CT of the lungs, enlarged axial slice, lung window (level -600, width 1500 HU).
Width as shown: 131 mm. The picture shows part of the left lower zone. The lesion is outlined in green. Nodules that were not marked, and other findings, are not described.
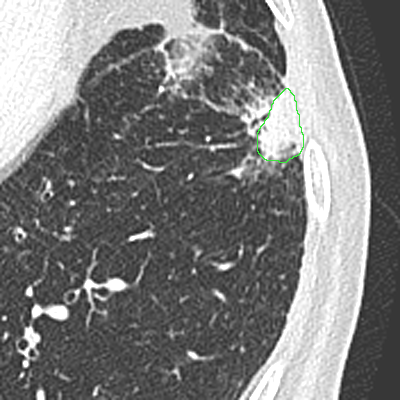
Findings: A solid pulmonary nodule is seen in the left lower zone; it measures about 23 x 14 mm on this slice.